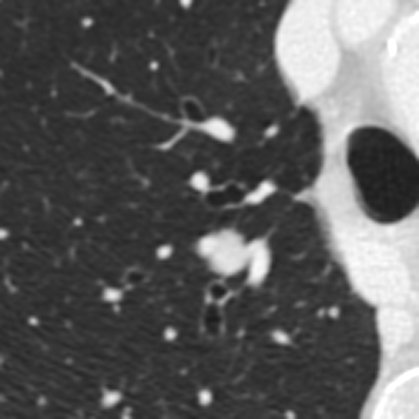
CT of the lungs, series of eight enlarged axial images, cranial to caudal, lung window.
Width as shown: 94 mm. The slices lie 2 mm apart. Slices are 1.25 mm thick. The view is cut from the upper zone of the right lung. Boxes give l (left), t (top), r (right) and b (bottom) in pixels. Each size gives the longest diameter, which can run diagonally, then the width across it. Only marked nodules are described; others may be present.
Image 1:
This slice shows a solid nodule of about 1.0 x 0.8 cm in the right upper zone. It is larger on the slices below. It lies within l=208, t=231, r=244, b=275.
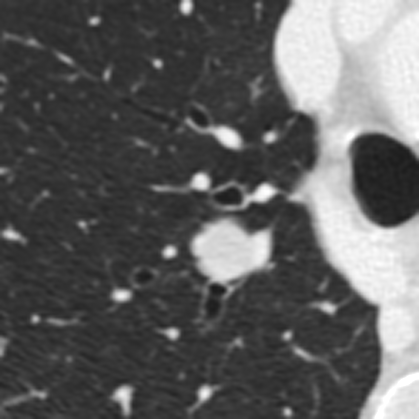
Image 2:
Solid nodule in the right upper zone, about 1.3 x 1.2 cm. Position: l=205, t=228, r=253, b=281.
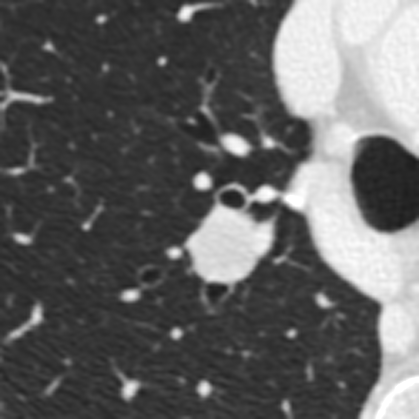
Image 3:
There is an ovoid solid nodule in the right upper zone, measuring about 1.8 x 1.3 cm. It is of uniform soft-tissue density and hides the vessels within it. Position: l=197, t=208, r=256, b=284.
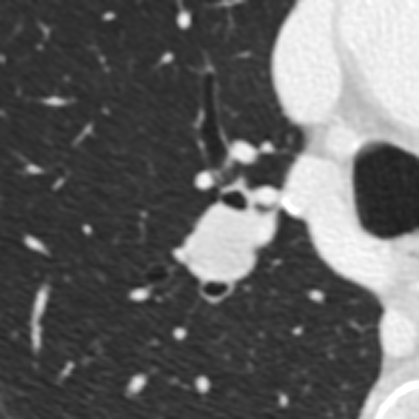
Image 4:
Round solid nodule in the right upper zone, about 1.6 x 1.4 cm. It lies within l=194, t=208, r=253, b=278.
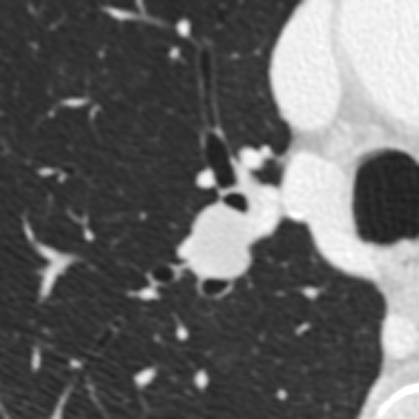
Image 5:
A solid nodule is seen in the upper zone of the right lung; it measures about 1.6 x 1.4 cm on this slice. Location on the image: l=194, t=208, r=247, b=278.
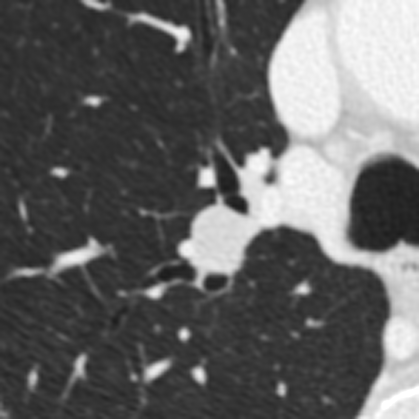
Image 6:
A solid nodule is seen in the right upper lung; it measures about 1.5 x 1.2 cm on this slice. Position: l=197, t=208, r=243, b=270.
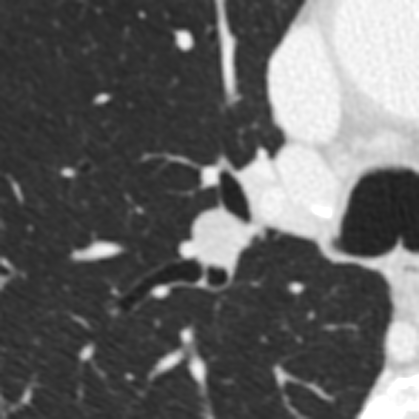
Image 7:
Solid nodule in the right upper lung, about 1.4 x 1.2 cm. It lies within l=197, t=211, r=244, b=270.
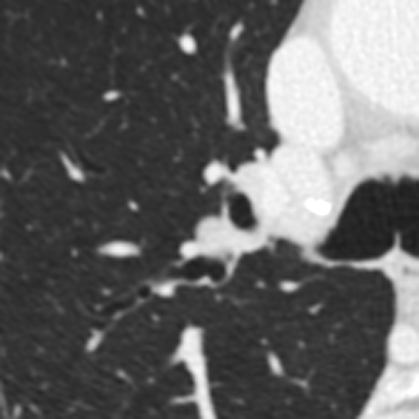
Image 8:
A solid nodule is seen in the upper zone of the right lung; it measures about 0.8 x 0.7 cm on this slice. This slice passes near its lower edge. Its bounding box is l=202, t=222, r=233, b=253.
Impression: Solid nodule in the upper zone of the right lung. It has a volume of about 1.9 mL and a craniocaudal extent of 15 mm.